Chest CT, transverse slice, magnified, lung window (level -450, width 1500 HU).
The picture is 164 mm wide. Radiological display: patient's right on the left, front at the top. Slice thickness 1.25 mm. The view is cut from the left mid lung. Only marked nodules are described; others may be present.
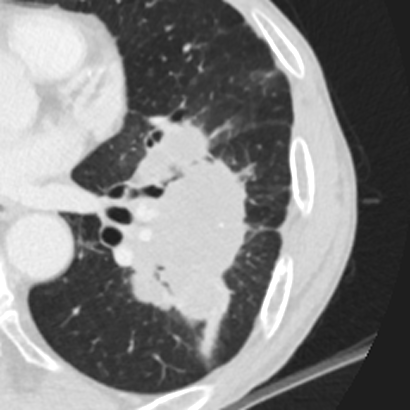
- Findings: This slice shows a solid mass of about 98 by 59 mm in the left mid lung.